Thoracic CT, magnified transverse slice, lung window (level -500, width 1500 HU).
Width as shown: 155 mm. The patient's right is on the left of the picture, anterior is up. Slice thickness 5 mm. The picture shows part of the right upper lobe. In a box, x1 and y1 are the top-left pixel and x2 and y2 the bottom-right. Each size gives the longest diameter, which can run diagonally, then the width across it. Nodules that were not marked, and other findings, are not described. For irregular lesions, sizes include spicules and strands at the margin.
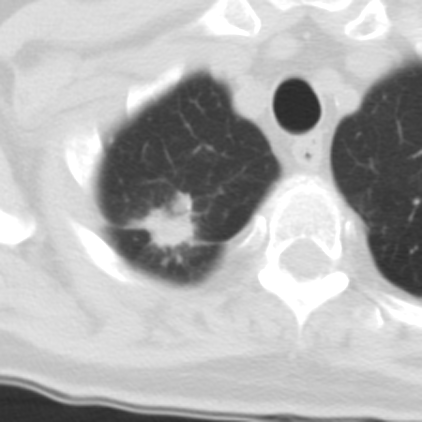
Findings: This slice shows a solid lung mass of about 26 x 21 mm in the right upper lobe. Location on the image: x1=128 y1=191 x2=196 y2=250.